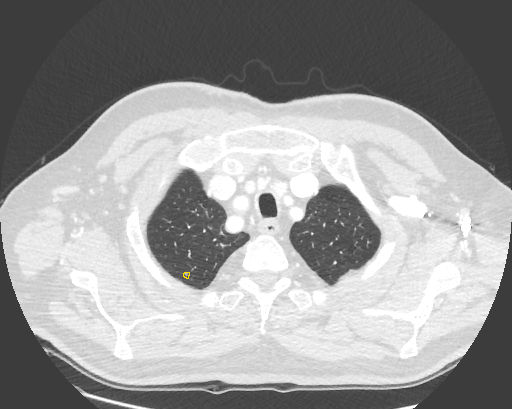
Chest CT, axial slice, lung window settings.
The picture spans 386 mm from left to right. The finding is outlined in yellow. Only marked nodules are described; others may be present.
There is a pulmonary nodule in the apical zone of the right lung, posterior, close to the pleura, measuring about 0.4 x 0.4 cm.